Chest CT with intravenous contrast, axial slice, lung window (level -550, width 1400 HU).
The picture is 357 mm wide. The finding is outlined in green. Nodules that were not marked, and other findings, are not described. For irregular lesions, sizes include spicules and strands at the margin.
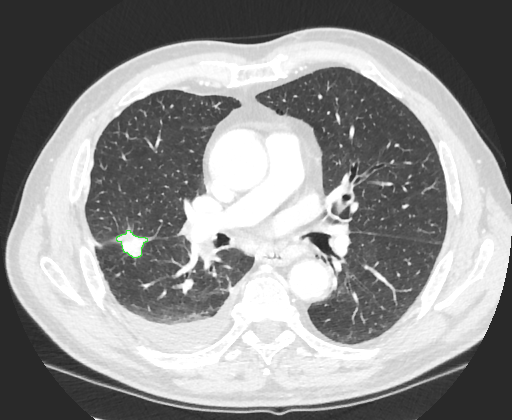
On this image: There is an irregular solid nodule in the right mid lung, measuring about 2.1 x 1.8 cm. It is dense throughout, with no ground-glass part.
Impression: Right mid lung: solid nodule, 2.1 cm.